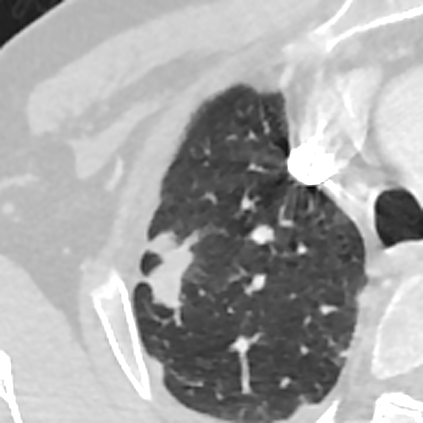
CT of the lungs, magnified axial image, lung window.
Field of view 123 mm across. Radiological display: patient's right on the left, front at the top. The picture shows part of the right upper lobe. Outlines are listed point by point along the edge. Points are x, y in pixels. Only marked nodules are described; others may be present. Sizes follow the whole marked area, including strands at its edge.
Cluster of touching nodules or irregular nodule in the right upper lobe, about 25 x 19 mm. It is larger on the slices below. Its edge follows (197, 231) (182, 244) (169, 230) (147, 243) (147, 250) (161, 260) (143, 278) (154, 292) (156, 305) (174, 310) (184, 307) (182, 278) (197, 260) (191, 251) (199, 243).